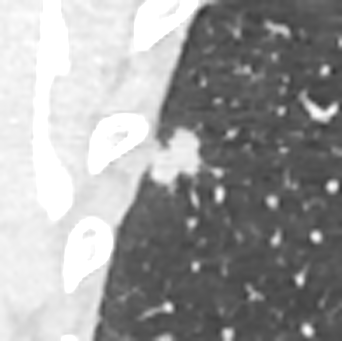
Chest CT, magnified coronal reconstruction, lung window (level -600, width 1500 HU).
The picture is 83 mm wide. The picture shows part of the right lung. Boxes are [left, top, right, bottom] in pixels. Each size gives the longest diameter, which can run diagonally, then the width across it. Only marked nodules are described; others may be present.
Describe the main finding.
This plane shows a solid nodule of about 16 by 13 mm in the right lung.
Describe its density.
It is of uniform soft-tissue density and hides the vessels within it.
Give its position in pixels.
Position: [147, 131, 201, 184].